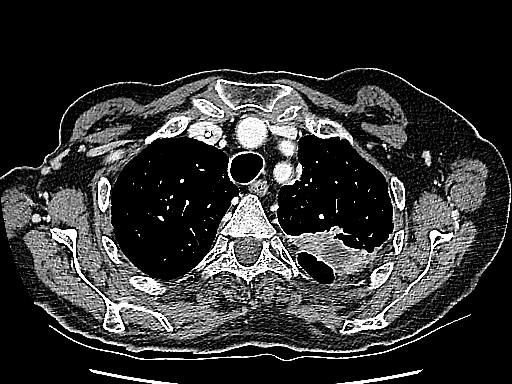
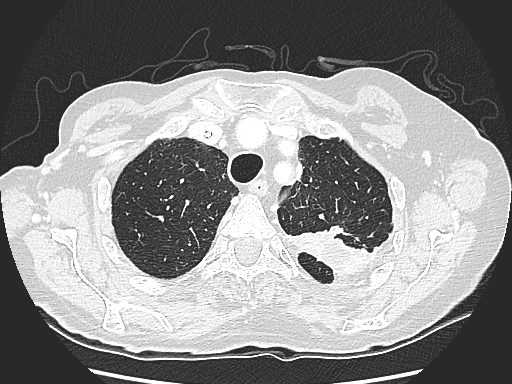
CT of the chest, contrast-enhanced, transverse slice, mediastinal window, then lung window.
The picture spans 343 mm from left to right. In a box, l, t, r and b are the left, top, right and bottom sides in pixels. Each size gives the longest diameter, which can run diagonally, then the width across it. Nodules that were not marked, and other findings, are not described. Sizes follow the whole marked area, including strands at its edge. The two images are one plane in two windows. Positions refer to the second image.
FINDINGS: There is a solid mass in the upper zone of the left lung, posterior, measuring about 73 by 38 mm. It is dense throughout, with no ground-glass part. It is of soft-tissue attenuation, about 80 HU. Location on the image: l=284, t=227, r=392, b=283.
IMPRESSION: Solid mass in the left upper zone, 73 mm.